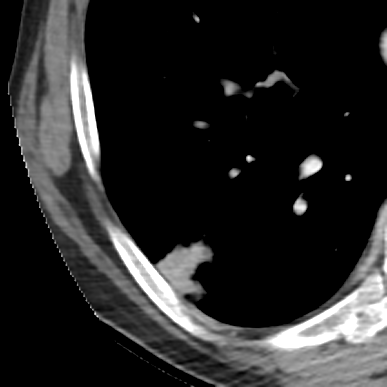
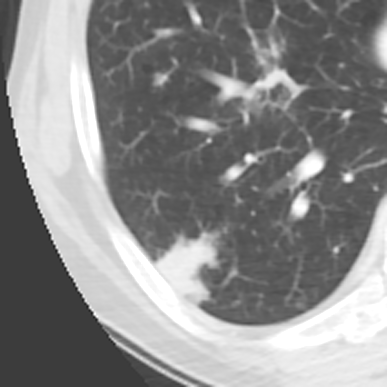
CT of the chest, axial slice, magnified, mediastinal window, then lung window.
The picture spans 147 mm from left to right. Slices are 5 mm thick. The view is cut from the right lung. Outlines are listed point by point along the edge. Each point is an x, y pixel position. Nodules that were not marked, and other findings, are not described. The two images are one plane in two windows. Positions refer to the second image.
Findings: There is a solid nodule in the right lung, abutting the pleura, measuring about 29 x 23 mm. Outline: (212, 234) (185, 238) (158, 263) (169, 285) (200, 307) (210, 299) (201, 271) (204, 267) (214, 270) (219, 265) (213, 254) (215, 237).
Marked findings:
29 mm solid nodule in the right lung.